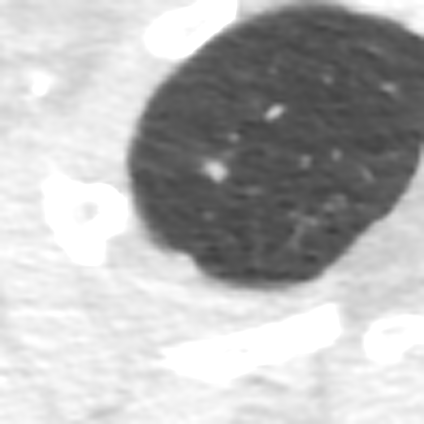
Chest CT, targeted transverse slice, lung window (level -600, width 1500 HU).
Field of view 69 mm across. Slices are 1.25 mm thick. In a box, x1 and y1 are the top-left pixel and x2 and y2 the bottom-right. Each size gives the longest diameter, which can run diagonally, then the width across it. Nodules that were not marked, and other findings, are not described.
Findings: Nodule in the lung, about 4 mm. Position: x1=208 y1=164 x2=228 y2=183.